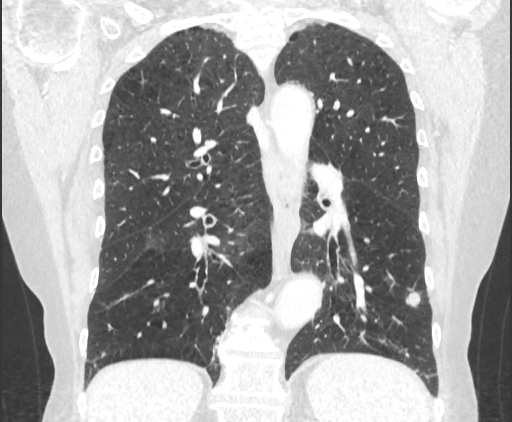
Thoracic CT with intravenous contrast, coronal reconstruction, lung window.
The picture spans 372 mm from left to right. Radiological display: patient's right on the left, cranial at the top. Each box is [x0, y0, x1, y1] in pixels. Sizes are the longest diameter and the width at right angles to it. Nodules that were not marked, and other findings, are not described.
A solid nodule is seen in the left lower lung; it measures about 13 x 11 mm on this plane. It is dense throughout, with no ground-glass part. Position: [406, 291, 421, 307].